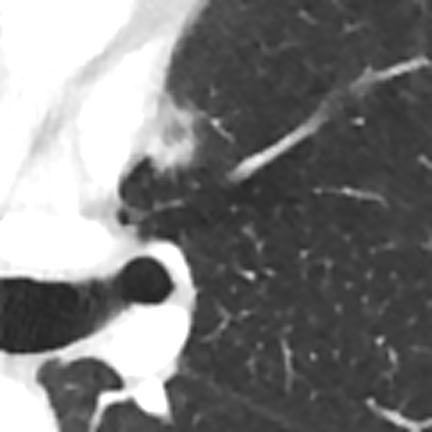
Chest CT, magnified axial slice, lung window settings.
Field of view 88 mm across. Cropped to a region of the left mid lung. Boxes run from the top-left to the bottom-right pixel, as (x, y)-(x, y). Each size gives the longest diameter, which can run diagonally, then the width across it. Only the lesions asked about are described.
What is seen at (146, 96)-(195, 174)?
Subsolid nodule in the left mid lung, against the mediastinum or hilum, about 16 x 10 mm.